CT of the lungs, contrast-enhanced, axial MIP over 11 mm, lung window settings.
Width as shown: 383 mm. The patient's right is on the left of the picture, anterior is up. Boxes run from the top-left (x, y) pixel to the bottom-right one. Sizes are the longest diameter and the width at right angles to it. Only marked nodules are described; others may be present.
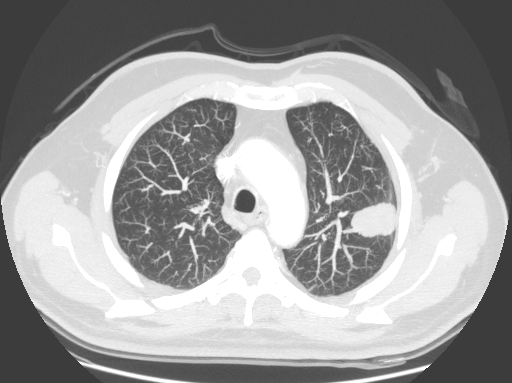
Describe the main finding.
A solid mass is seen in the left upper lobe; it measures about 41 x 25 mm on this projection.
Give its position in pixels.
Its bounding box is (350, 203) to (401, 236).